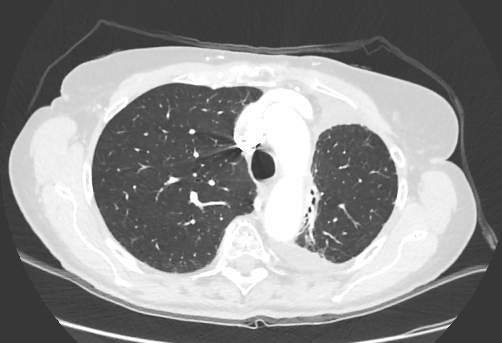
CT of the lungs, contrast-enhanced, axial slice, lung window (level -600, width 1500 HU).
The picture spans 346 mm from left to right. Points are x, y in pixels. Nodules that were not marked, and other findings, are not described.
There is a nodule in the upper zone of the left lung, peripheral, measuring about 3 mm. It lies at (386, 169).